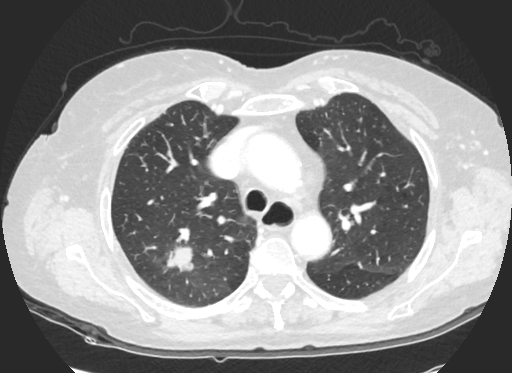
Thoracic CT, contrast-enhanced, axial image, lung window settings.
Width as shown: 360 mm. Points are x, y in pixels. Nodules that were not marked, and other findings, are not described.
This slice shows a solid lung nodule of about 1.9 x 1.4 cm in the right lung, posteriorly. It lies at (183, 257).